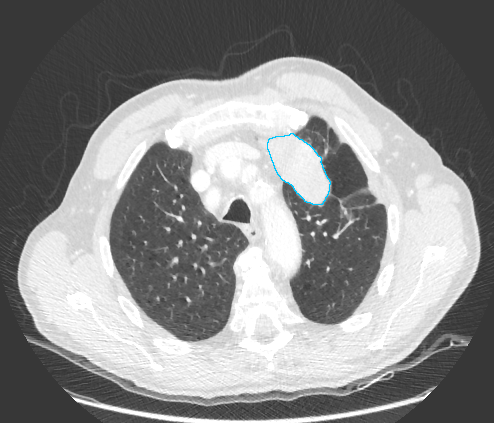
CT of the chest, contrast-enhanced, axial slice through the upper lungs, lung window (level -600, width 1500 HU).
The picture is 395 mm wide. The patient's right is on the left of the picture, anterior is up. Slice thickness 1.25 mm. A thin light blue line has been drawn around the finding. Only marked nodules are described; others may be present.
On this image: Solid mass in the left upper lung, about 66 x 34 mm.